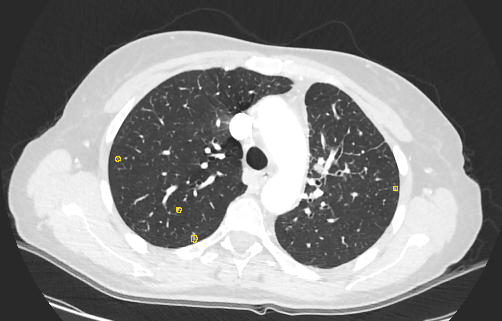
Chest CT, transverse slice, lung window (level -550, width 1400 HU).
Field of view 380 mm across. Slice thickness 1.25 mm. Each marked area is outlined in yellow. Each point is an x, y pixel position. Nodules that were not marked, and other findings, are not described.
FINDINGS: This slice shows four pulmonary nodules. (1) Nodule, 3 mm, in the right upper zone, at (117, 158). (2) Nodule, 3 mm, in the right upper zone, posteriorly, away from the chest wall, at (178, 209). (3) Nodule, 4 mm, in the right upper lung, posteriorly, at (194, 238). (4) 3 mm nodule in the upper zone of the left lung, at (395, 188).
Conclusion: Four pulmonary nodules in both lungs, the largest 4 mm on this slice.